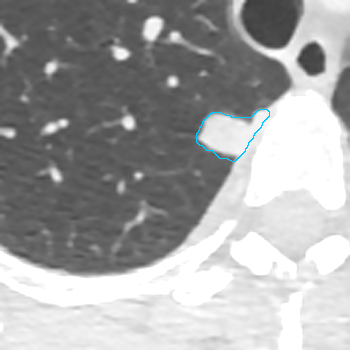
CT of the chest, enlarged axial slice, lung window.
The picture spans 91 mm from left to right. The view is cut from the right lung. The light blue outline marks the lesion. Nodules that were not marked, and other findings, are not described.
- Findings: This slice shows a solid nodule of about 2.0 x 1.3 cm in the right lung.